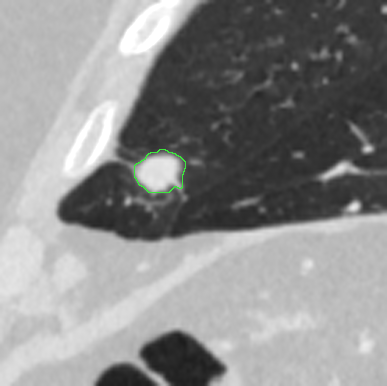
Chest CT, enlarged sagittal reformatted image, lung window (level -450, width 1500 HU).
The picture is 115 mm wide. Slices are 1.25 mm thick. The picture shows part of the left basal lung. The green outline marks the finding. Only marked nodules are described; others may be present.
FINDINGS: Solid nodule in the left basal zone, about 1.5 x 1.2 cm. It is dense throughout, with no ground-glass part.